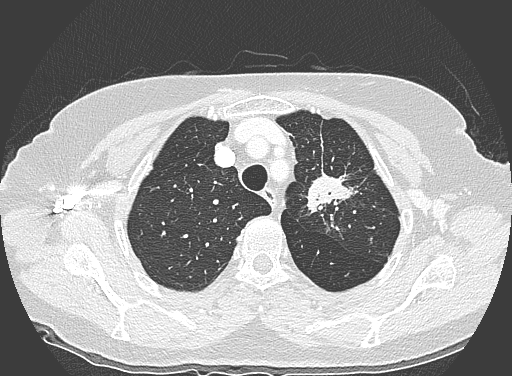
CT of the chest, contrast-enhanced, axial slice at the level of the upper lung zones, lung window.
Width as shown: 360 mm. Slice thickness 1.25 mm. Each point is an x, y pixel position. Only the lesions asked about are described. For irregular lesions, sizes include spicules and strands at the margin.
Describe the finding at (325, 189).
Solid mass in the left upper lung, about 38 by 28 mm.